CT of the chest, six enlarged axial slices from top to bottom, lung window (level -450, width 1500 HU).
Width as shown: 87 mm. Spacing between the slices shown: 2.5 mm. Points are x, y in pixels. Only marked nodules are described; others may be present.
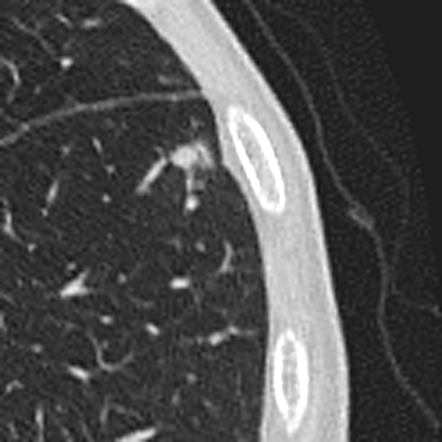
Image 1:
Solid nodule in the lung, about 0.9 x 0.8 cm. It lies at (196, 159).
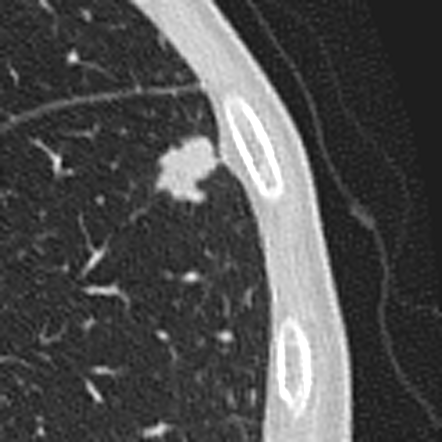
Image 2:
A solid nodule is seen in the lung, abutting the pleura; it measures about 1.5 x 1.2 cm on this slice. It is of uniform soft-tissue density and hides the vessels within it.
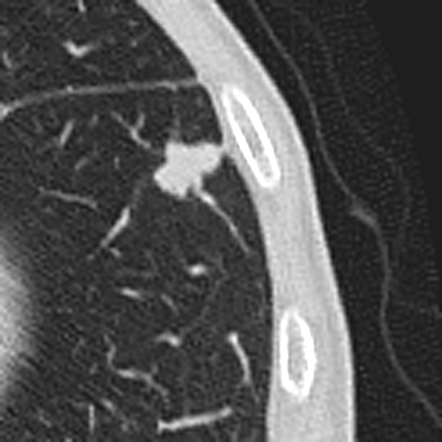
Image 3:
A solid nodule is seen in the lung, in contact with the chest wall pleura; it measures about 1.5 x 1.1 cm on this slice.
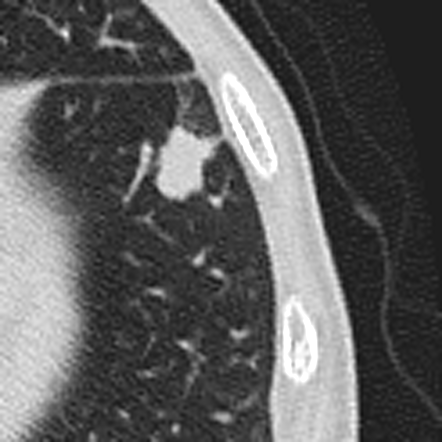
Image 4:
A solid nodule is seen in the lung, in contact with the chest wall pleura; it measures about 1.6 x 1.3 cm on this slice.
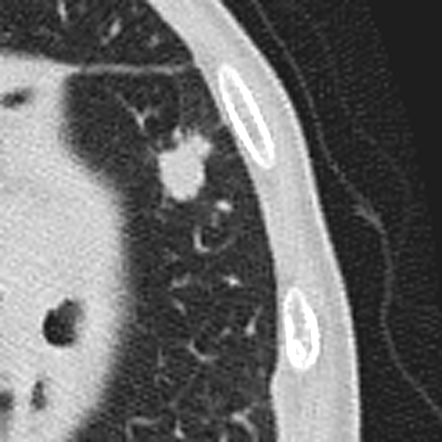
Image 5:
A solid nodule is seen in the lung, against the costal pleura; it measures about 1.5 x 1.1 cm on this slice.
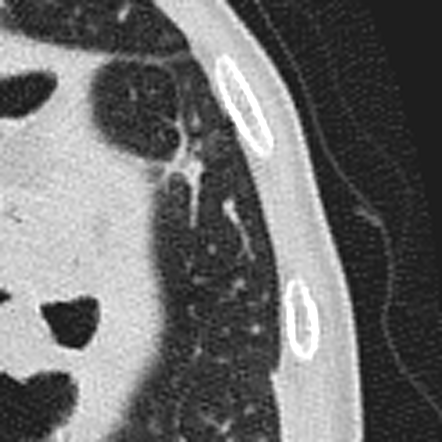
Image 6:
This slice shows a solid nodule of about 0.6 x 0.4 cm in the lung. Location on the image: (193, 171).
Conclusion: Solid nodule in the lung, up to 1.6 cm on these images.